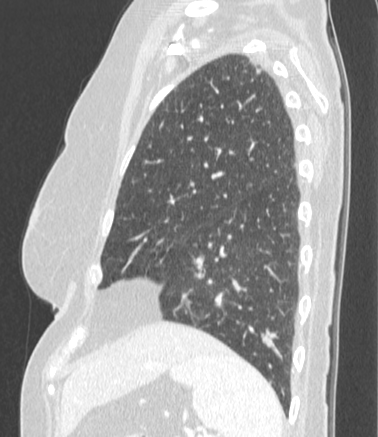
Chest CT with intravenous contrast, sagittal reconstruction, lung window settings.
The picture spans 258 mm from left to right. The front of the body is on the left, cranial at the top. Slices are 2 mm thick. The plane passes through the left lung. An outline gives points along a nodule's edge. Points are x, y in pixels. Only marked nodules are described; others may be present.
Findings: This plane shows an irregularly shaped solid nodule of about 13 x 11 mm in the left lower lobe, posteriorly. It is dense throughout, with no ground-glass part. Outline: 265,330 261,334 264,344 266,344 267,347 272,347 272,345 274,344 273,339 277,336 277,334 271,333 269,330.